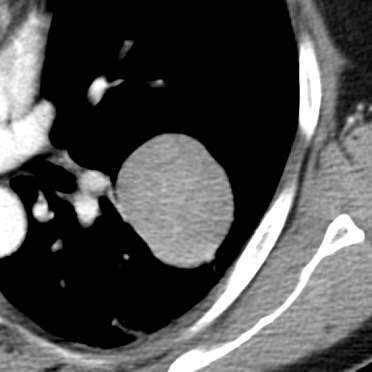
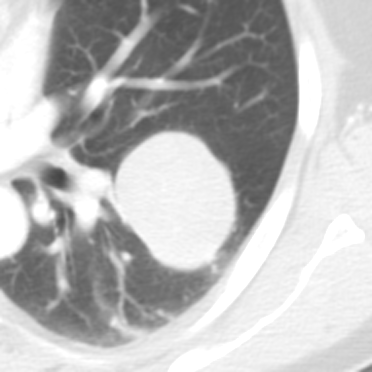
Thoracic CT, targeted axial slice, mediastinal window, then lung window.
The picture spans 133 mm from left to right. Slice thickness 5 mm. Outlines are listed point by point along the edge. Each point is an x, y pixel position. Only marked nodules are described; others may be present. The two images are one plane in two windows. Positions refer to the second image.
Description: This slice shows a solid mass of about 5.3 x 4.2 cm in the lung. It is of uniform soft-tissue density and hides the vessels within it. On the soft-tissue window it remains visible, about 60 HU. Outline: 155,129 130,142 121,153 115,165 113,180 115,198 123,220 157,262 181,272 198,272 213,261 237,223 231,171 204,138 185,135 173,129.
Impression: 5.3 cm solid mass in the lung.